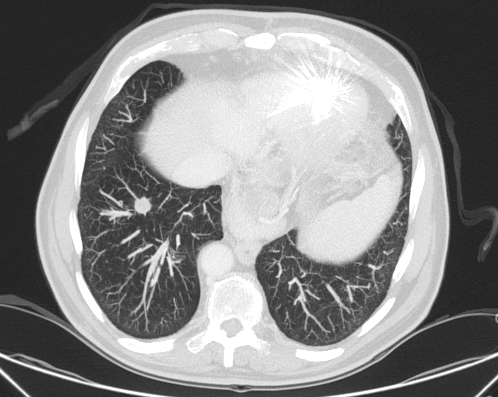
Chest CT with intravenous contrast, 11 mm axial MIP, lung window.
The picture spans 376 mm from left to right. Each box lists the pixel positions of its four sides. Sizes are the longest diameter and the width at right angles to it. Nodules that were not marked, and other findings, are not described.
This projection shows a solid nodule of about 1.6 x 1.4 cm in the right lower lung. It lies within left=134, top=196, right=151, bottom=216.